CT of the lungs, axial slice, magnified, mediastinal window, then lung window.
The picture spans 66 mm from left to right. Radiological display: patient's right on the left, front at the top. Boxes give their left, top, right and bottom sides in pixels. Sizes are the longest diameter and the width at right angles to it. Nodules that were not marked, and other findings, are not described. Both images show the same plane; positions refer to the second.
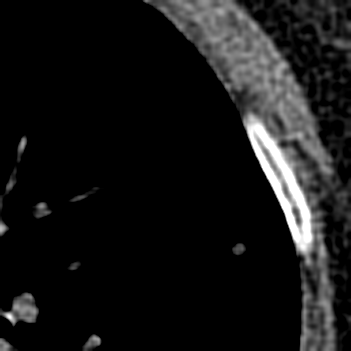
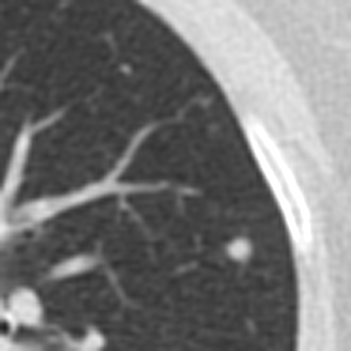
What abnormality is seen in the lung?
Nodule in the lung, close to the pleura, about 4 mm.
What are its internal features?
Distance to the pleura is about 6 mm.
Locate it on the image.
Its bounding box is left=230, top=238, right=252, bottom=259.